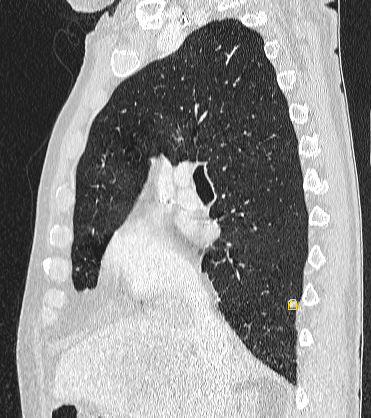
CT of the chest, contrast-enhanced, sagittal reformat, lung window settings.
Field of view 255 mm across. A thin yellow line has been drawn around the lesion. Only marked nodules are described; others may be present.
This plane shows a solid nodule of about 6 mm in the lower lobe, posteriorly. It is dense throughout, with no ground-glass part.